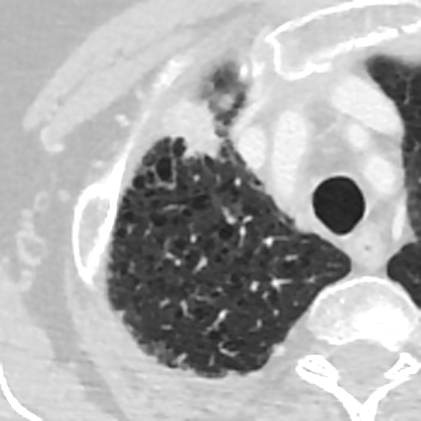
Thoracic CT, four magnified axial slices from top to bottom, lung window settings.
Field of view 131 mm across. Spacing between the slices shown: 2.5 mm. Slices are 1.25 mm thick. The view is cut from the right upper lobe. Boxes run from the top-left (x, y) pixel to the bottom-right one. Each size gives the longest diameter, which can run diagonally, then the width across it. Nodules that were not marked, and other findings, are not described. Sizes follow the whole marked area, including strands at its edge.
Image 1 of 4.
A lesion is seen in the right upper lobe; it measures about 21 by 16 mm on this slice. Position: (161, 99) to (222, 155).
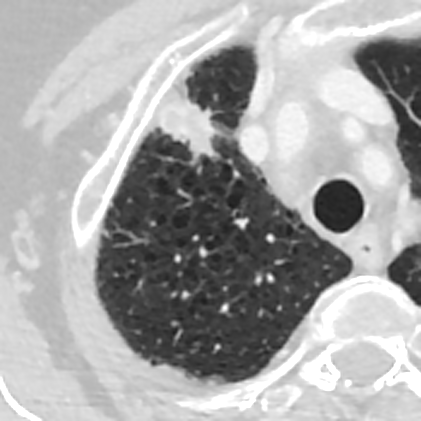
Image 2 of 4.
There is a lesion in the right upper lobe, measuring about 21 by 14 mm. Position: (161, 99) to (213, 155).
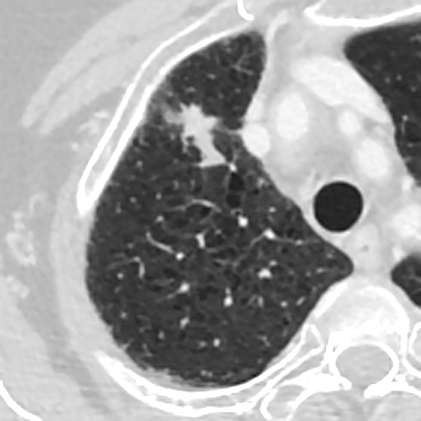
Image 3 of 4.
A lesion is seen in the right upper lobe; it measures about 20 by 11 mm on this slice. Its bounding box is (183, 106) to (223, 165).
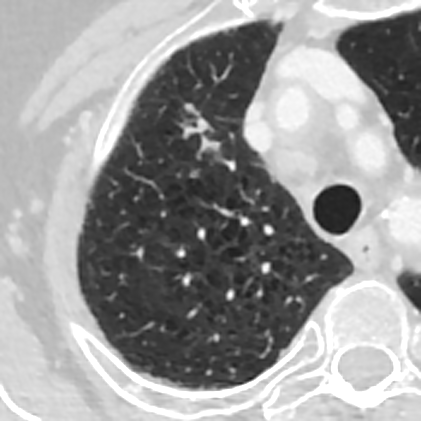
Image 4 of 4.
There is a lesion in the right upper lobe, measuring about 12 by 8 mm. This slice passes near its lower edge. Location on the image: (185, 120) to (220, 150).
Summary: Lesion in the right upper lobe, up to 21 mm on these images.